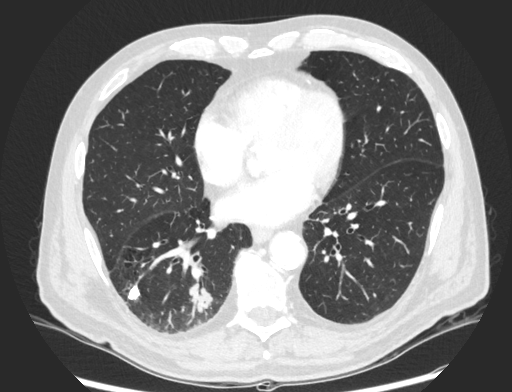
Chest CT with intravenous contrast, transverse slice, lung window.
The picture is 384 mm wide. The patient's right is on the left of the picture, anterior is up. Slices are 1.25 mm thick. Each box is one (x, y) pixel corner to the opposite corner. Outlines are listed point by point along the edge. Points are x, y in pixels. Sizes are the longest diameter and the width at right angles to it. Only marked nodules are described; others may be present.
Findings: This slice shows two pulmonary nodules. (1) Pulmonary nodule, 1.2 x 0.8 cm, in the right lower lobe, posterior, within (129, 285) to (140, 299). (2) Solid pulmonary nodule, 2.3 x 1.6 cm, in the right mid lung, posterior, outline 197,284 190,290 190,295 192,297 191,302 200,312 203,313 209,307 212,301 212,297 203,288 200,291 201,293 200,295 198,293 199,284.
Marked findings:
Two pulmonary nodules in the right lung, the largest 2.3 cm on this slice.